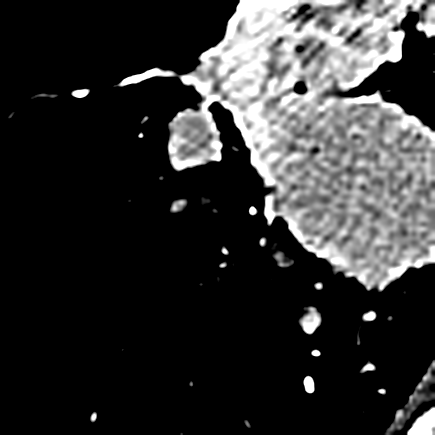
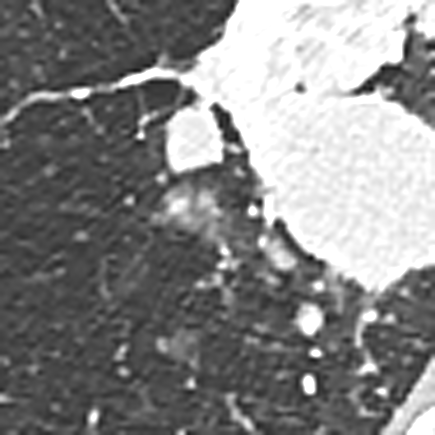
Thoracic CT, magnified axial slice, shown in a soft-tissue window and a lung window.
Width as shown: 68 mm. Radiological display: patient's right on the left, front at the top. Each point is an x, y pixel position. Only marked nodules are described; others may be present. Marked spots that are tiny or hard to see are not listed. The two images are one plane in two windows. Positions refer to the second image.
Description: Lesion in the lung, surrounded by aerated lung, about 0.6 x 0.4 cm. It lies at (311, 328).
Impression: Lesion in the lung, 0.5 cm in average diameter.